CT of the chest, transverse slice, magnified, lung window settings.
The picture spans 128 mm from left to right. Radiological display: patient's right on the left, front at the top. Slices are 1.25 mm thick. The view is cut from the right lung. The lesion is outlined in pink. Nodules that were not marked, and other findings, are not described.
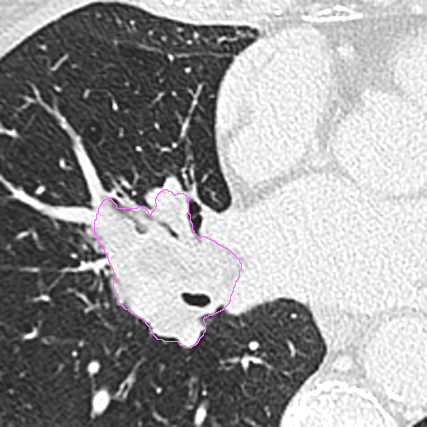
- Findings: This slice shows a solid mass of about 5.0 x 3.7 cm in the right lung.